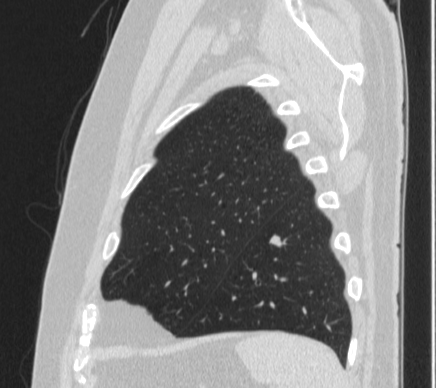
Chest CT, sagittal reconstruction, lung window settings.
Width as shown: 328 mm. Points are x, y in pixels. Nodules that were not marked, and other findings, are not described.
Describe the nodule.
Lobulated or irregular solid nodule in the lung, about 10 by 7 mm.
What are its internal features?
It is of uniform soft-tissue density and hides the vessels within it.
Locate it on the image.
Location on the image: (275, 239).